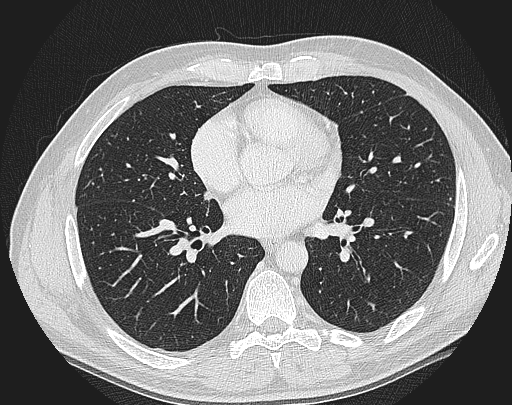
Thoracic CT with intravenous contrast, seven axial slices from top to bottom, lung window.
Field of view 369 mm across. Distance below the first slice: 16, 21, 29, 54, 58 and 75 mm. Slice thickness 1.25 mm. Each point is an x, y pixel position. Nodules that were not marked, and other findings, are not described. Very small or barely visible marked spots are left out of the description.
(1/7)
There is a solid nodule in the right lung, measuring about 7 mm. Location on the image: (207, 195).
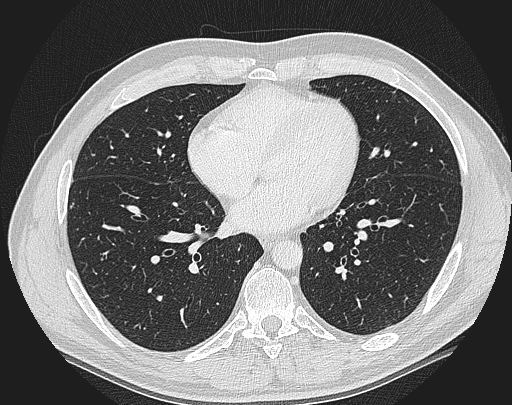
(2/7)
This slice shows an irregular nodule or cluster of touching nodules of about 3 mm in the lower zone of the right lung, abutting the pleura. It lies at (74, 204).
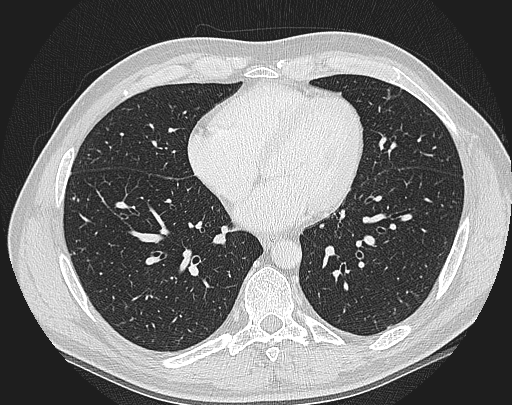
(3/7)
There are three pulmonary nodules on this slice. (1) 3 mm nodule in the lower zone of the right lung, peripheral, at (74, 198). (2) Nodule, 4 mm, in the lower zone of the right lung, close to the pleura, at (78, 200). (3) 3 mm nodule in the lower zone of the right lung, surrounded by aerated lung, at (88, 199).
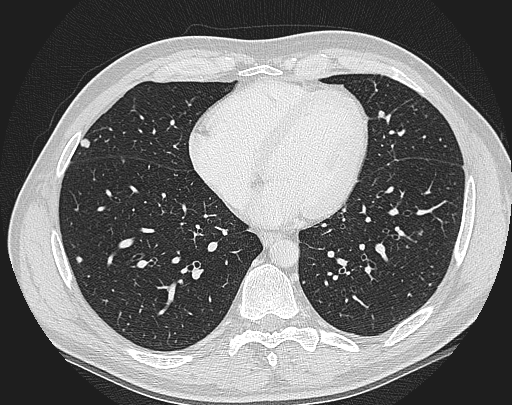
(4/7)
There are four pulmonary nodules on this slice. (1) Nodule, 5 mm, in the right lower lung, subpleural, at (79, 259). (2) 7 mm solid nodule in the right lower zone, anteriorly, against the costal pleura, at (85, 143). (3) 3 mm nodule in the left lower zone, posteriorly, at (304, 282). (4) 5 mm nodule in the left lower zone, anteriorly, at (381, 113).
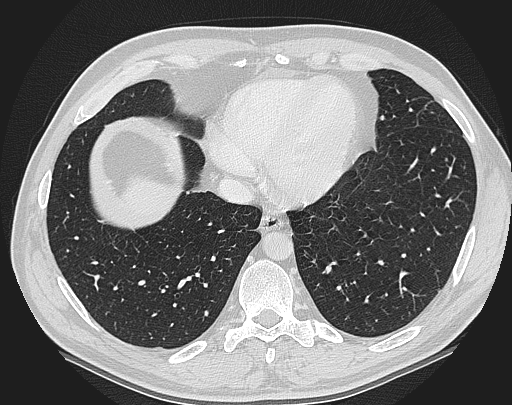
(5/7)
There are three pulmonary nodules on this slice. (1) Nodule, 3 mm, in the right lower lung, at (68, 251). (2) Nodule, 4 mm, in the right lower zone, posteriorly, at (207, 312). (3) Nodule, 5 x 3 mm, in the left lower lung, anteriorly, at (382, 118).
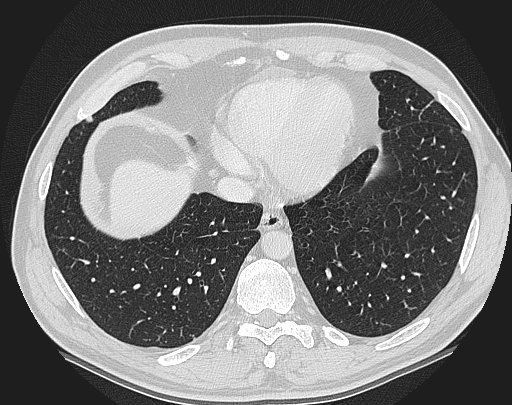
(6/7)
This slice shows a nodule of about 5 mm in the lower zone of the right lung, anteriorly, against the costal pleura. Location on the image: (90, 119).
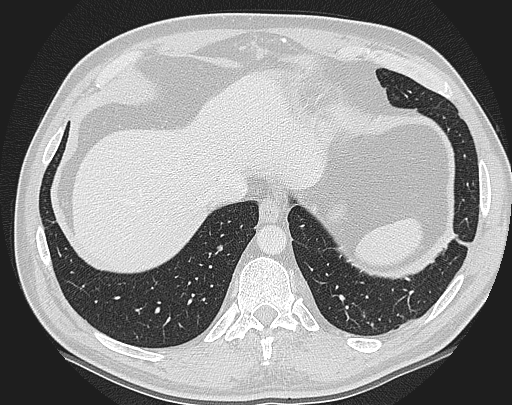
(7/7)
Nodule in the right lower zone, away from the chest wall, about 5 mm. Position: (220, 248).
Summary: Multiple pulmonary nodules in both lungs.